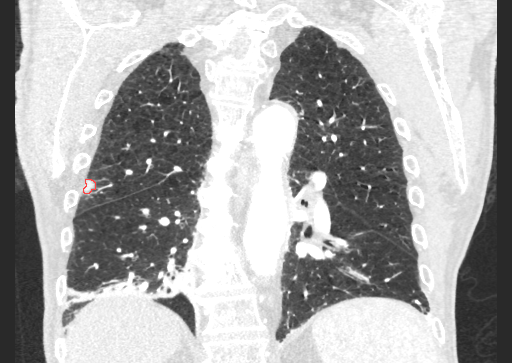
Chest CT with intravenous contrast, coronal reformat, lung window.
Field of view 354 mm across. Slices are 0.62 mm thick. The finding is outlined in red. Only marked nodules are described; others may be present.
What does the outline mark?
A solid lung nodule is seen in the right lung; it measures about 9 mm on this plane.
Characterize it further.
It is of uniform soft-tissue density and hides the vessels within it.